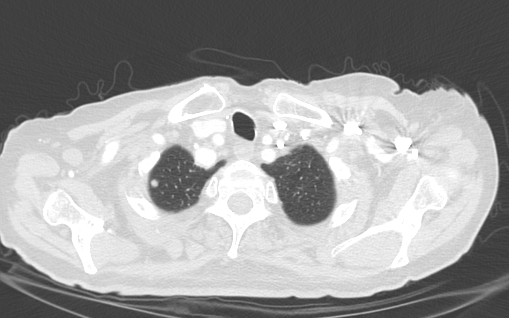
CT of the lungs, five axial slices from top to bottom, lung window (level -600, width 1600 HU).
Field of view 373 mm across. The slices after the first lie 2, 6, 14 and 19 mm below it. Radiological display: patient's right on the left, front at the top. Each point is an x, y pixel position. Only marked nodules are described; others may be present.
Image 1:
There is a solid nodule in the right upper lobe, peripheral, measuring about 7 x 5 mm. Position: (154, 183).
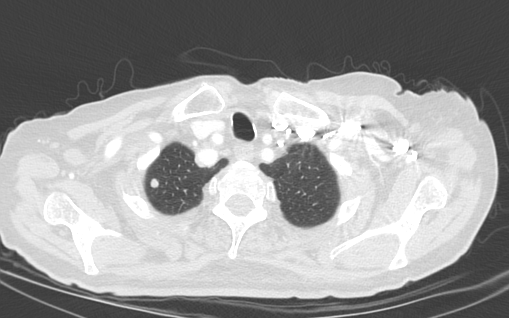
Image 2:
There is a solid nodule in the right upper lobe, peripheral, measuring about 8 x 6 mm. It is dense throughout, with no ground-glass part. It lies at (154, 183).
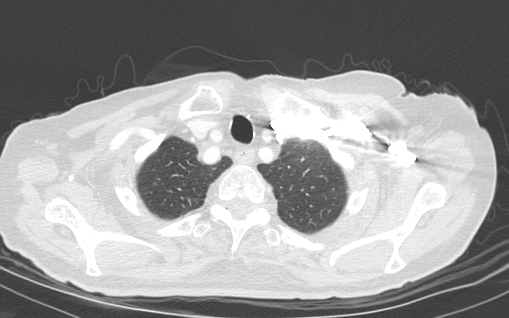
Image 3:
This slice shows a solid nodule of about 3 mm in the right upper lobe. This slice passes near its lower edge. Location on the image: (154, 183).
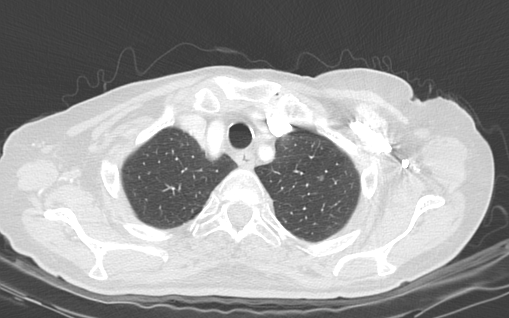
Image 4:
There is a nodule in the left upper lobe, surrounded by aerated lung, measuring about 5 x 3 mm. Location on the image: (322, 177).
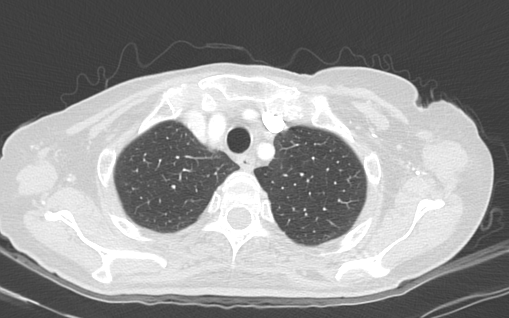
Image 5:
This slice shows a nodule of about 3 mm in the right upper lobe. It lies at (218, 169).
IMPRESSION: These slices show multiple nodules in both lungs.